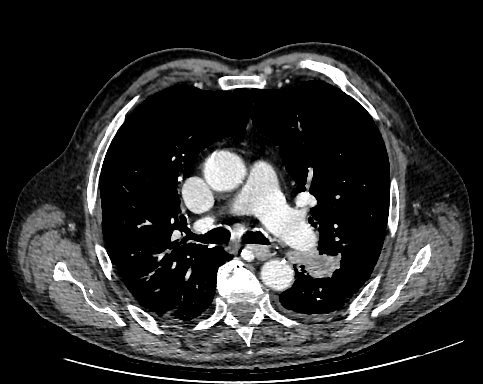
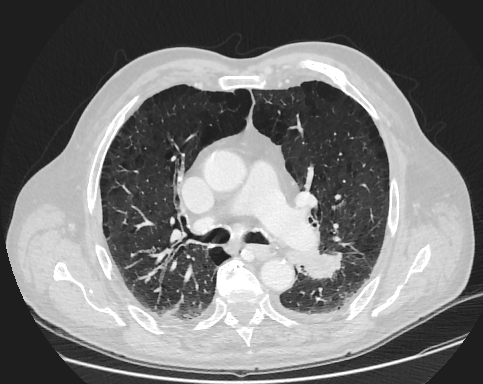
Thoracic CT, contrast-enhanced, axial image through the mid lungs, shown in a soft-tissue window and a lung window.
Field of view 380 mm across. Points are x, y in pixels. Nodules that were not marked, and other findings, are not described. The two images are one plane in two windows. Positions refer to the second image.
FINDINGS: This slice shows a solid mass of about 45 x 26 mm in the left mid lung, posterior, abutting the mediastinal or hilar structures. It is of soft-tissue attenuation, about 70 HU. It lies at (319, 266).
Conclusion: Left mid zone: solid mass, 45 mm.